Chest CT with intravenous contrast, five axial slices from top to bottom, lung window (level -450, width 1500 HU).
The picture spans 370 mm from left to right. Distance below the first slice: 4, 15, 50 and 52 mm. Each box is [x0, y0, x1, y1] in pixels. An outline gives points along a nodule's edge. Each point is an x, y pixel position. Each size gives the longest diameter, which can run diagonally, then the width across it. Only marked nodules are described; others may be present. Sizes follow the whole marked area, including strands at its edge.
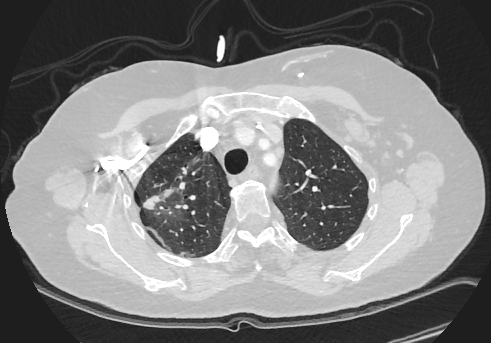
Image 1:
There is a cluster of touching nodules or irregular nodule in the right upper lobe, measuring about 28 by 10 mm. Its edge follows 174,189 165,189 163,192 162,198 160,198 158,195 151,197 144,203 143,208 153,210 154,206 159,201 165,201 165,199 168,198 172,194.
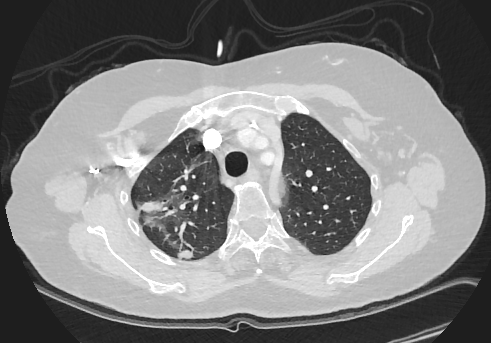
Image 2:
Three nodules are seen on this slice. (1) 12 by 9 mm solid pulmonary nodule in the right upper lobe, within [143, 215, 155, 226]. (2) Solid pulmonary nodule, 20 by 10 mm, in the right upper lobe, within [137, 201, 163, 214]. (3) Solid pulmonary nodule, 13 by 8 mm, in the upper zone of the right lung, posterior, in contact with the chest wall pleura, within [177, 249, 193, 259].
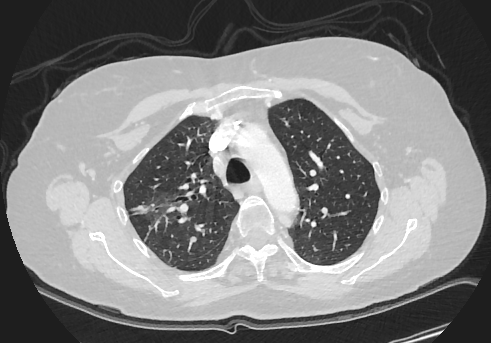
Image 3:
There are two pulmonary nodules on this slice. (1) 14 by 7 mm solid pulmonary nodule in the right upper lobe, within [131, 205, 149, 213]. (2) Solid pulmonary nodule, 6 mm, in the right upper zone, posterior, within [191, 237, 197, 243].
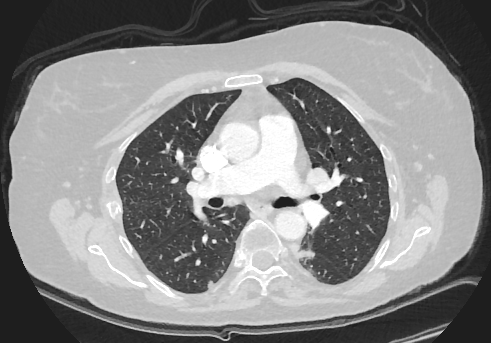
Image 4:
Two nodules are seen on this slice. (1) 6 mm pulmonary nodule in the mid zone of the right lung, posteriorly, within [208, 281, 215, 288]. (2) 13 by 8 mm solid pulmonary nodule in the mid zone of the left lung, posteriorly, within [299, 250, 315, 258].
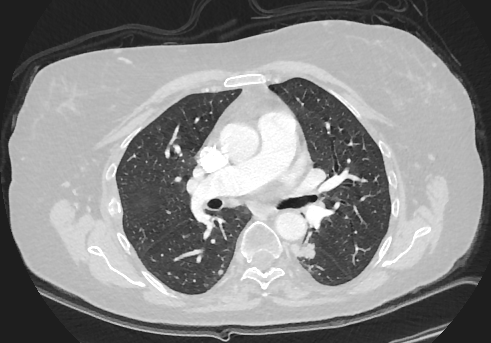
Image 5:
Two nodules are seen on this slice. (1) Pulmonary nodule, 5 mm, in the right mid zone, posteriorly, abutting the mediastinal or hilar structures, at (220, 272). (2) Solid pulmonary nodule, 16 by 13 mm, in the left mid zone, posteriorly, against the mediastinum or hilum, within [298, 243, 316, 260].
Summary: These slices show multiple nodules in both lungs.